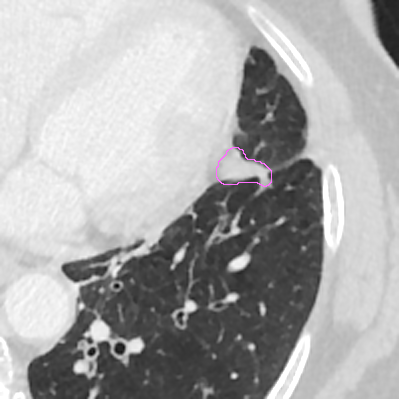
Chest CT, enlarged transverse slice, lung window (level -450, width 1500 HU).
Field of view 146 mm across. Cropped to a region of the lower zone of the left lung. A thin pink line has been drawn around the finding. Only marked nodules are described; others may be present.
On this image: Solid nodule in the left lower zone, about 20 by 13 mm.